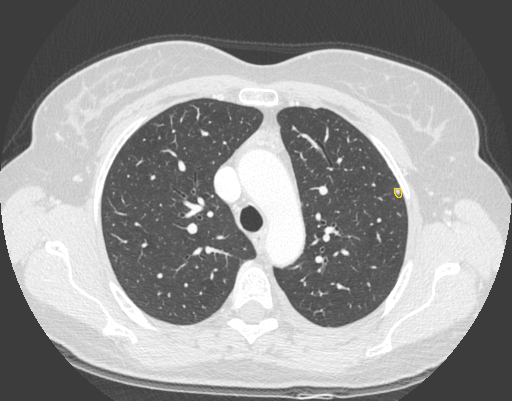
CT of the chest, contrast-enhanced, axial slice, lung window (level -600, width 1600 HU).
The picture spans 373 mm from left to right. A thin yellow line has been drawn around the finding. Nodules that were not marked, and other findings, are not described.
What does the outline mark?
There is a lung nodule in the left upper lung, abutting the pleura, measuring about 6 x 4 mm.